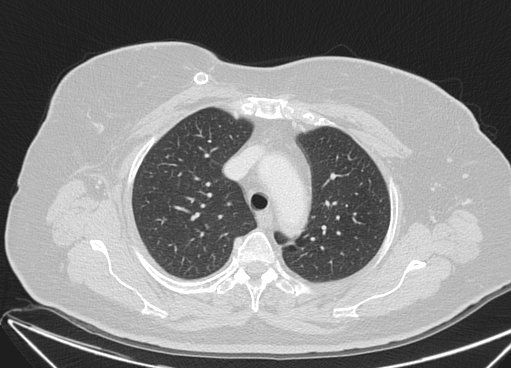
CT of the chest, contrast-enhanced, seven axial slices from top to bottom, lung window settings.
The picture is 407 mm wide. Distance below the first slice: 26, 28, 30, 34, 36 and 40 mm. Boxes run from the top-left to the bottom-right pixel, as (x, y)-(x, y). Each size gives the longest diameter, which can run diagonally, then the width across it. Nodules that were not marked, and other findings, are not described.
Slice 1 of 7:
No nodule is recorded at this level.
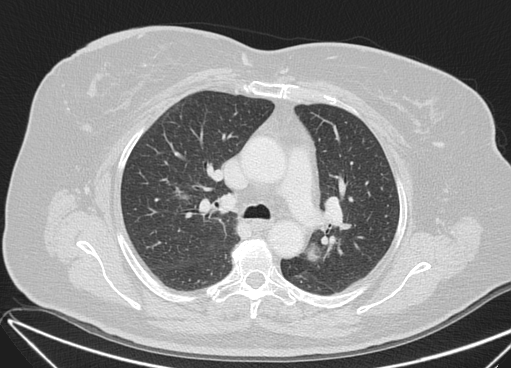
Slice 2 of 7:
A solid nodule is seen in the left lung, posterior; it measures about 16 by 12 mm on this slice. Position: (306, 243)-(319, 262).
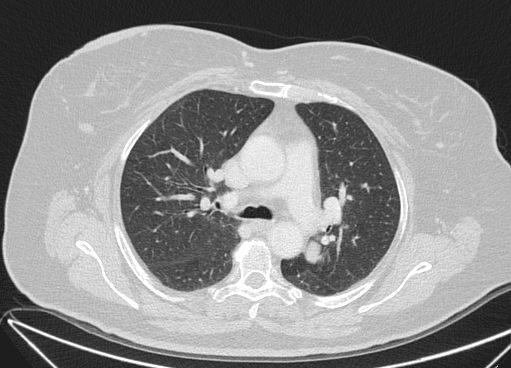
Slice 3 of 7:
Solid nodule in the left lung, posterior, about 20 by 16 mm. Position: (304, 240)-(322, 264).
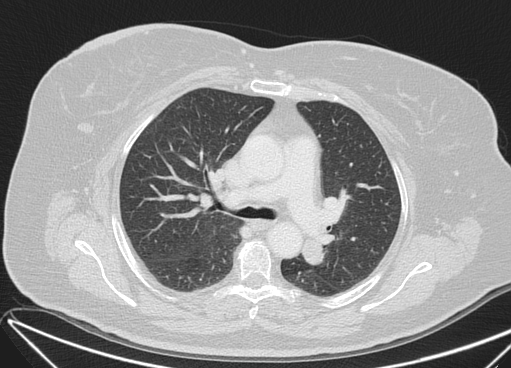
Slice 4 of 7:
A solid nodule is seen in the left lung, posterior; it measures about 23 by 18 mm on this slice. Its bounding box is (302, 239)-(325, 265).
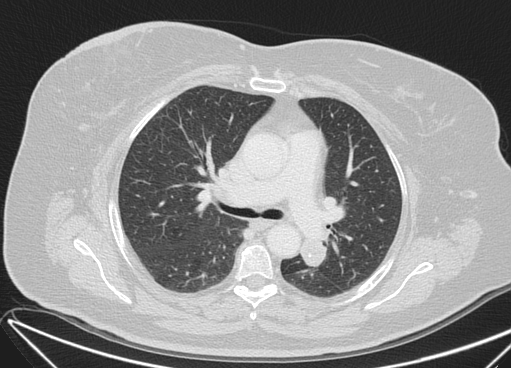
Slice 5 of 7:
Solid nodule in the left lung, posteriorly, about 25 by 22 mm. It contains calcification. It lies within (300, 238)-(327, 268).
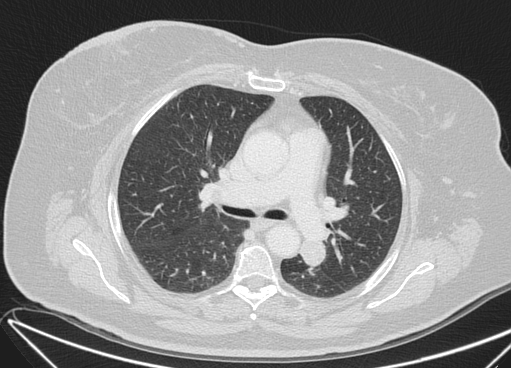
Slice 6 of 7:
This slice shows a solid nodule of about 24 by 21 mm in the left lung, posteriorly. Location on the image: (299, 240)-(326, 267).
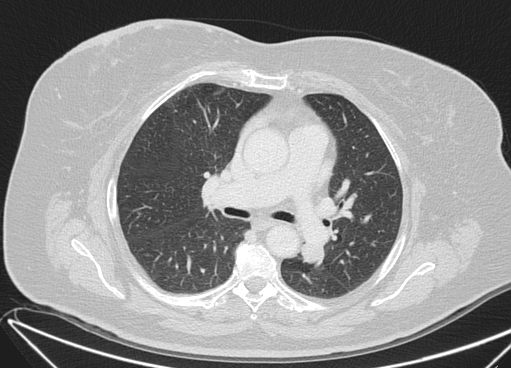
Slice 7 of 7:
Solid nodule in the left lung, posteriorly, about 21 by 19 mm. Location on the image: (300, 243)-(324, 264).
IMPRESSION: Solid nodule in the left lung, up to 25 mm on these images.